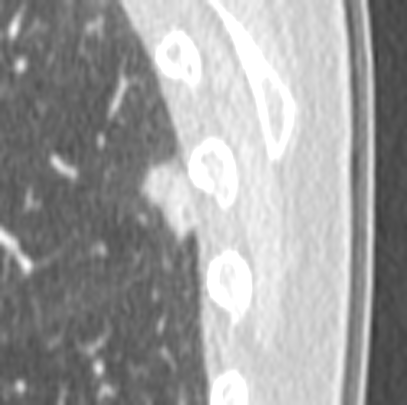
CT of the chest, enlarged sagittal reformat, lung window settings.
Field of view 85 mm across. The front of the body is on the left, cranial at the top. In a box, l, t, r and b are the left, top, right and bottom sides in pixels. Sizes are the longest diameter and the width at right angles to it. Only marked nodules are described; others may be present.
Findings: Solid nodule in the lung, about 1.8 x 1.0 cm. It is of uniform soft-tissue density and hides the vessels within it. Its bounding box is l=146, t=162, r=191, b=242.